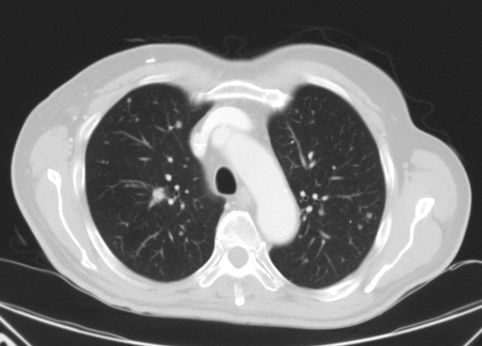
Chest CT with intravenous contrast, axial slice, lung window (level -450, width 1500 HU).
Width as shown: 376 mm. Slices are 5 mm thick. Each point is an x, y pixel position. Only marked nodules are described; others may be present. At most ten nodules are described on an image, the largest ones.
FINDINGS: Numerous pulmonary nodules are seen on this slice. (1) 4 mm lung nodule in the right upper lung, anterior, subpleural, at (130, 99). (2) Lung nodule, 4 mm, in the upper zone of the right lung, anterior, away from the chest wall, at (137, 119). (3) Solid lung nodule, 13 by 9 mm, in the right upper lung, at (159, 194). (4) Lung nodule, 6 mm, in the right upper zone, anteriorly, at (179, 125). (5) Lung nodule, 4 mm, in the upper zone of the right lung, posteriorly, surrounded by aerated lung, at (180, 233). (6) 4 mm lung nodule in the right upper zone, at (187, 159). (7) 3 mm lung nodule in the upper zone of the left lung, anterior, at (296, 111). (8) Lung nodule, 4 mm, in the left upper lung, posterior, surrounded by aerated lung, at (306, 261). (9) 5 by 3 mm lung nodule in the left upper lung, at (360, 227). (10) Lung nodule, 6 mm, in the left upper zone, peripheral, at (368, 215).
Impression: Multiple pulmonary nodules in both lungs, up to 13 mm here.